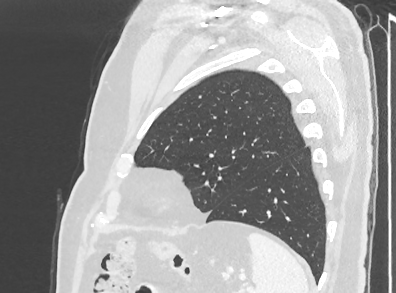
Thoracic CT, contrast-enhanced, sagittal reconstruction, lung window settings.
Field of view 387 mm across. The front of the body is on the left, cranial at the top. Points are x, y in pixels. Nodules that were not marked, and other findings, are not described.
FINDINGS: Nodule in the upper lobe, about 0.3 x 0.2 cm. It lies at (199, 96).